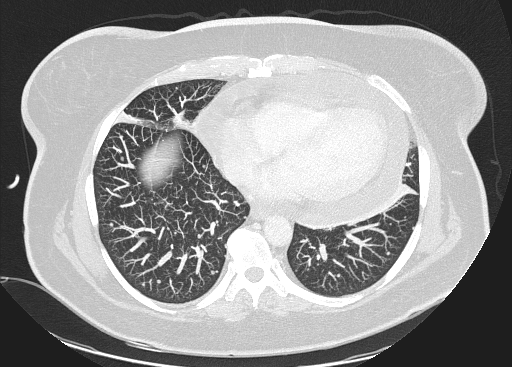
CT of the chest, contrast-enhanced, axial maximum intensity projection, 11 mm slab, lung window (level -450, width 1500 HU).
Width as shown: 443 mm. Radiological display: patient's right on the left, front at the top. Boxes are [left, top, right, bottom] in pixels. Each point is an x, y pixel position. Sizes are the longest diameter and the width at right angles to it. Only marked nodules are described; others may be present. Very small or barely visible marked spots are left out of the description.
- Findings: At least three nodules are seen on this projection. (1) 8 x 5 mm pulmonary nodule, posterior, within [210, 270, 219, 275]. (2) Pulmonary nodule, 6 mm, in the lower zone of the left lung, posteriorly, at (338, 276). (3) Pulmonary nodule, 5 mm, in the left lower lung, at (413, 228).
- Impression: Multiple pulmonary nodules, up to 8 mm here.